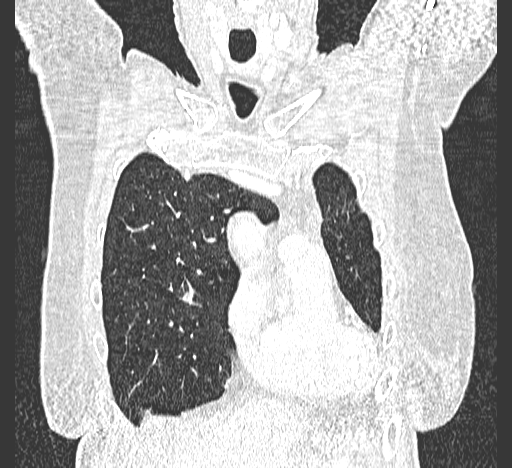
CT of the chest, contrast-enhanced, coronal reformatted image, lung window settings.
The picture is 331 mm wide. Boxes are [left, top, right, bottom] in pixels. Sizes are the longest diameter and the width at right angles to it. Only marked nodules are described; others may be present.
On this image: Solid nodule in the right lung, about 1.0 x 0.7 cm. It is dense throughout, with no ground-glass part. It lies within [183, 290, 194, 301].
Summary: Solid nodule in the right lung, 1.0 cm.